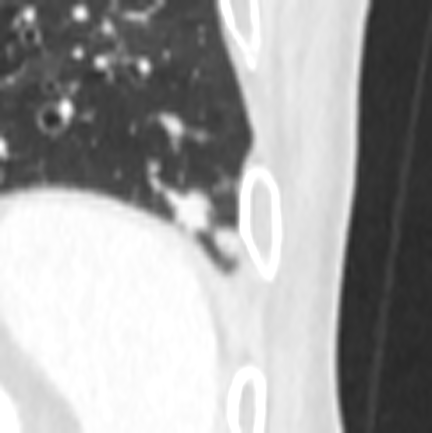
CT of the chest, coronal reformatted image, magnified, lung window (level -550, width 1400 HU).
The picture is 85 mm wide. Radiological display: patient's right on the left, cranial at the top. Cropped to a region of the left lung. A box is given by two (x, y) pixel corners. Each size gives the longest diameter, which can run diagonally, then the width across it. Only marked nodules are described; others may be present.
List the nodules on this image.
Two nodules are seen on this plane. (1) 1.1 x 0.8 cm solid nodule in the left lung, within (167, 191)-(211, 228). (2) Solid nodule, 0.6 x 0.4 cm, in the left lung, within (216, 223)-(238, 254).